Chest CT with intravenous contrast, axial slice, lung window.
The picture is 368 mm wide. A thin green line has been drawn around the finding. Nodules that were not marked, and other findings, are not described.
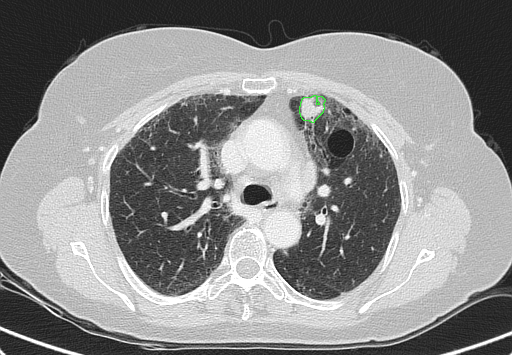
Findings: A solid pulmonary nodule is seen in the left lung, anteriorly; it measures about 20 by 16 mm on this slice. It is of uniform soft-tissue density and hides the vessels within it.